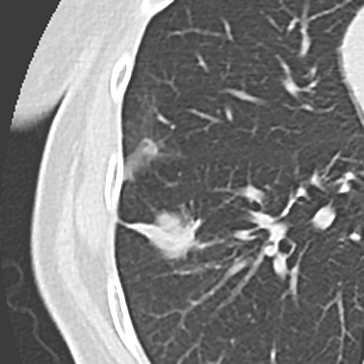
Thoracic CT, axial slice, magnified, lung window settings.
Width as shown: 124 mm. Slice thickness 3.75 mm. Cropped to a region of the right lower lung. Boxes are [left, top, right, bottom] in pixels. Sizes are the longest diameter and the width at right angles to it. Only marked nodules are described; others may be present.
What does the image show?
This slice shows a solid lung mass of about 17 by 15 mm in the right lower zone.
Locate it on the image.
It lies within [151, 212, 194, 260].